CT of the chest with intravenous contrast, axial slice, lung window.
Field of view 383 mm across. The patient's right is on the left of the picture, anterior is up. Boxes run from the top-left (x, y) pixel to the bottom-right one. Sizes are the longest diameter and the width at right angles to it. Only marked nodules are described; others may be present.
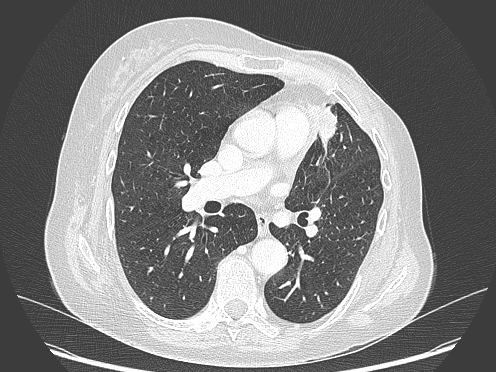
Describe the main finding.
This slice shows a solid mass of about 3.0 x 1.4 cm in the left lung, anteriorly.
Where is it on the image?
Location on the image: (319, 107) to (336, 145).